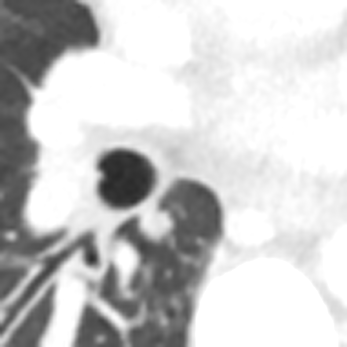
Thoracic CT, magnified transverse slice, lung window.
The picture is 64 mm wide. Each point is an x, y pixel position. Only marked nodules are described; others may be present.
- Findings: There is a rounded solid nodule in the lung, against the mediastinum or hilum, measuring about 7 mm.
- Position: (158, 224).